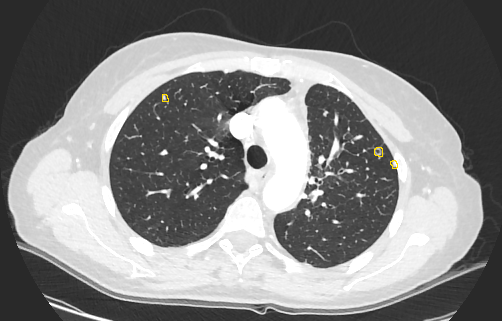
CT of the chest, transverse slice, lung window (level -550, width 1400 HU).
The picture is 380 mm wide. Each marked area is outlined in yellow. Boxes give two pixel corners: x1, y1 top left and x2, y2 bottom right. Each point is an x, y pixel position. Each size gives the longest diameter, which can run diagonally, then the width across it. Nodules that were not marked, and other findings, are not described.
- Findings: This slice shows three pulmonary nodules. (1) Pulmonary nodule, 0.5 x 0.4 cm, in the right upper zone, anterior, subpleural, at (164, 96). (2) Pulmonary nodule, 0.6 x 0.6 cm, in the upper zone of the left lung, close to the pleura, within x1=375 y1=148 x2=381 y2=155. (3) 0.5 x 0.4 cm pulmonary nodule in the upper zone of the left lung, in contact with the chest wall pleura, at (393, 163).
- Impression: Multiple pulmonary nodules in both lungs, up to 0.6 cm here.